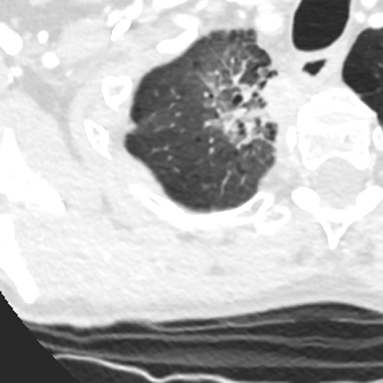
Chest CT, transverse slice, magnified, lung window settings.
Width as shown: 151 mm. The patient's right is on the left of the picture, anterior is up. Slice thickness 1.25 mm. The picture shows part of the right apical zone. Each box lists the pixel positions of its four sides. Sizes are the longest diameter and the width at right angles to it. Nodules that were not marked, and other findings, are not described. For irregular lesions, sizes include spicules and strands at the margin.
FINDINGS: This slice shows a mass of about 4.9 x 3.4 cm in the right apical zone. Location on the image: left=219, top=66, right=305, bottom=190.